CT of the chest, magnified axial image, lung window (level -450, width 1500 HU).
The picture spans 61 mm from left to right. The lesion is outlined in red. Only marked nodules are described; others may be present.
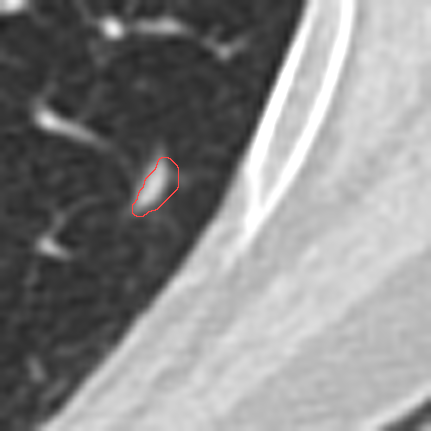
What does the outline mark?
Nodule in the lung, about 0.9 x 0.4 cm.